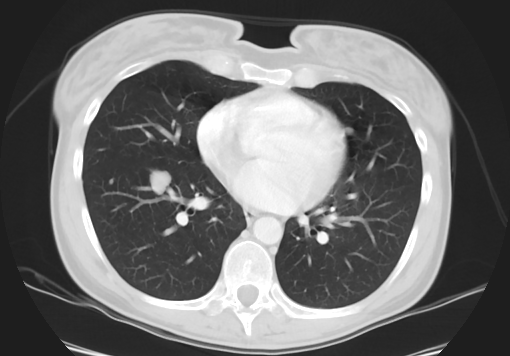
Chest CT with intravenous contrast, an overview slice, then enlarged views.
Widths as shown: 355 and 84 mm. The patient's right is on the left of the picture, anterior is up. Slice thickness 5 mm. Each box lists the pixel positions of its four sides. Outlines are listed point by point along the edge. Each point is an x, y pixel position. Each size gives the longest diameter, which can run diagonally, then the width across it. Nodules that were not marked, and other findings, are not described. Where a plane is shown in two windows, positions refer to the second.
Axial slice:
This slice shows two pulmonary nodules. (1) 18 x 16 mm solid nodule in the right lower zone, surrounded by aerated lung, outline (165, 170) (154, 171) (150, 176) (151, 189) (156, 194) (164, 193) (168, 185) (171, 183) (171, 177) (169, 173). (2) 7 mm nodule in the left lower lung, anterior, within left=345, top=127, right=354, bottom=135.
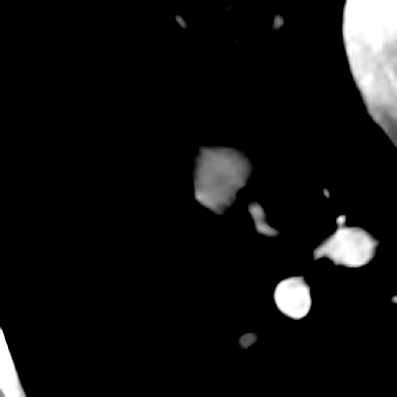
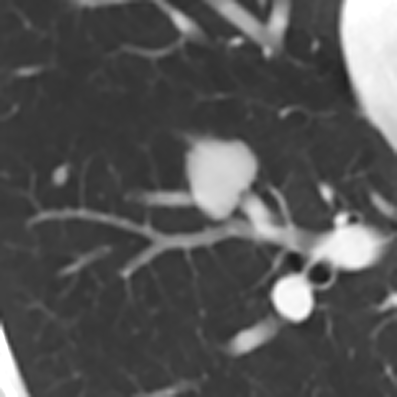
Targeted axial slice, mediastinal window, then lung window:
There is a solid nodule in the lower zone of the right lung, away from the chest wall, measuring about 18 x 16 mm. It is dense throughout, with no ground-glass part. Its outline runs through (237, 138) (202, 141) (187, 159) (190, 200) (209, 219) (235, 215) (249, 188) (258, 181) (258, 162) (251, 148).
Summary: These slices show multiple nodules in both lungs.